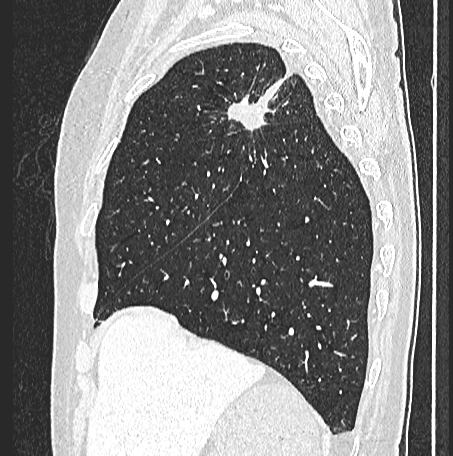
CT of the lungs, sagittal reformatted image, lung window settings.
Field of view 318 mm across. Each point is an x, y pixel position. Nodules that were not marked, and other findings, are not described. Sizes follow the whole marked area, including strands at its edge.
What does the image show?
This plane shows an irregularly shaped solid mass of about 3.6 x 2.3 cm in the upper lobe.
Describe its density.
It is of uniform soft-tissue density and hides the vessels within it.
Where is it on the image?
It lies at (252, 116).